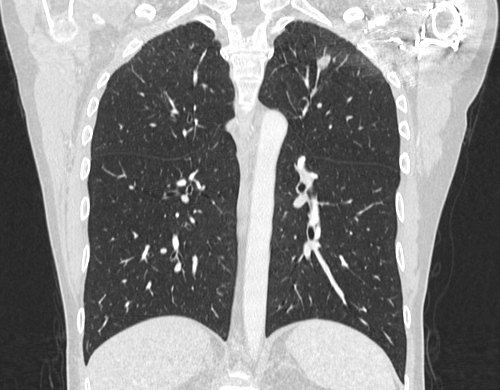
CT of the chest, coronal reformat, lung window.
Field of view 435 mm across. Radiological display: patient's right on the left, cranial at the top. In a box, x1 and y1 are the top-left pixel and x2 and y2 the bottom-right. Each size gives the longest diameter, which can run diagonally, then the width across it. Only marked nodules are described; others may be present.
Description: This plane shows a solid nodule of about 14 by 11 mm in the left upper zone. It is of uniform soft-tissue density and hides the vessels within it. Location on the image: x1=318 y1=55 x2=330 y2=68.
Conclusion: Upper zone of the left lung: solid nodule, 14 mm.